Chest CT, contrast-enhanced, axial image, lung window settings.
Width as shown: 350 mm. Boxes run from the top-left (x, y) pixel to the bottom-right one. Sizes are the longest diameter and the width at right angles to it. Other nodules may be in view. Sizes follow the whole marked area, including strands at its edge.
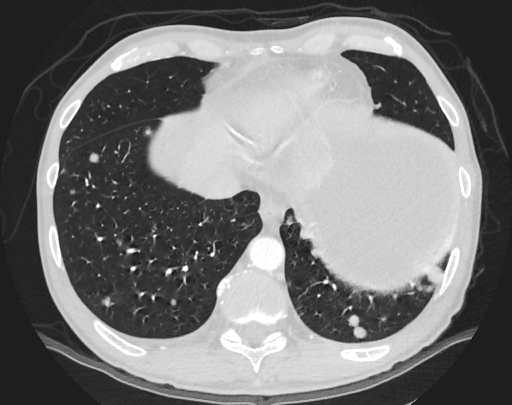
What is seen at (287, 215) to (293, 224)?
Nodule in the basal zone of the left lung, about 7 mm.
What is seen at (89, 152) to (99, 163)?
Round nodule in the right lower zone, surrounded by aerated lung, about 9 mm.
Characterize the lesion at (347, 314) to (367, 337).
Irregular nodule or cluster of touching nodules in the basal zone of the left lung, posterior, close to the pleura, about 18 by 10 mm.